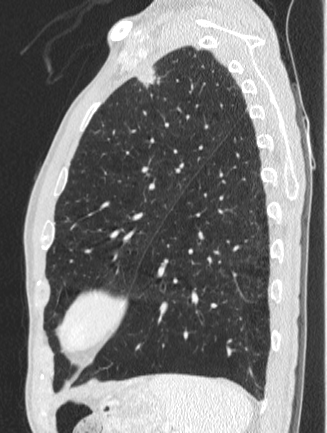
CT of the chest, contrast-enhanced, sagittal reformat, lung window settings.
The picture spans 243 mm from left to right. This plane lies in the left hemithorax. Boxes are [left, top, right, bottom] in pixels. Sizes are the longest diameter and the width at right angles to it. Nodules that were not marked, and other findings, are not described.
{"findings": "Solid nodule in the left upper lobe, anterior, about 1.7 x 1.5 cm.", "position": "[136, 66, 156, 88].", "impression": "1.7 cm solid nodule in the left upper lobe."}